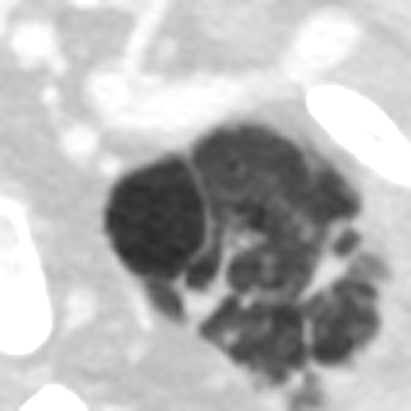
CT of the chest, enlarged axial image, lung window (level -500, width 1500 HU).
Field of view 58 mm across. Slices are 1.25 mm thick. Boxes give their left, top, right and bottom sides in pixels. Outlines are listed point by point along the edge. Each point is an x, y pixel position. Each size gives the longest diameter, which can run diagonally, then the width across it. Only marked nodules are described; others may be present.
This slice shows at least two nodules. (1) 1.1 x 1.0 cm irregular nodule or cluster of touching nodules, outline (231, 255) (203, 288) (172, 281) (192, 321) (203, 321) (222, 298) (242, 295) (229, 280). (2) 0.9 x 0.4 cm nodule, within left=305, top=251, right=356, bottom=305.